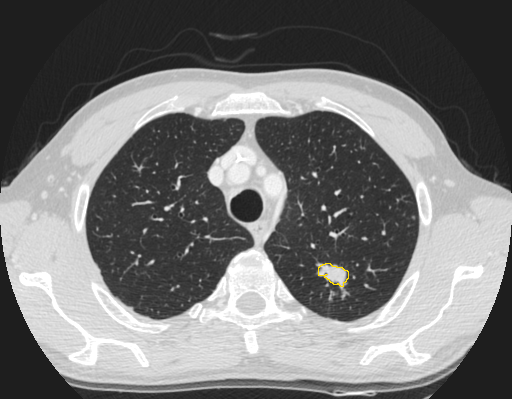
Thoracic CT with intravenous contrast, axial image, lung window (level -450, width 1500 HU).
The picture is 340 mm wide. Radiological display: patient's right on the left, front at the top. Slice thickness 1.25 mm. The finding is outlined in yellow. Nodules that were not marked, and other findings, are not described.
FINDINGS: This slice shows a solid nodule of about 20 by 11 mm in the upper zone of the left lung, posteriorly.